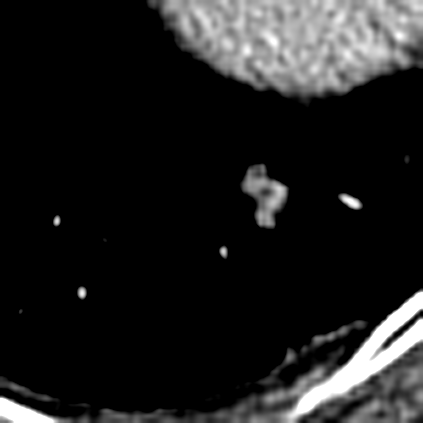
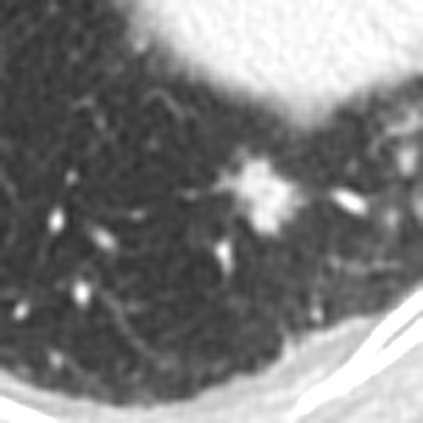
Chest CT, enlarged transverse slice, shown in a soft-tissue window and a lung window.
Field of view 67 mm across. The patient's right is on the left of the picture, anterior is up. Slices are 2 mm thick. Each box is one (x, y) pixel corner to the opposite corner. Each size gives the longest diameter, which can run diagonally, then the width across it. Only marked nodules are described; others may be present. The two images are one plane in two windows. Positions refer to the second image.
FINDINGS: There is a solid nodule in the lung, measuring about 14 by 10 mm. Position: (234, 156) to (305, 238).
Impression: 14 mm solid nodule in the lung.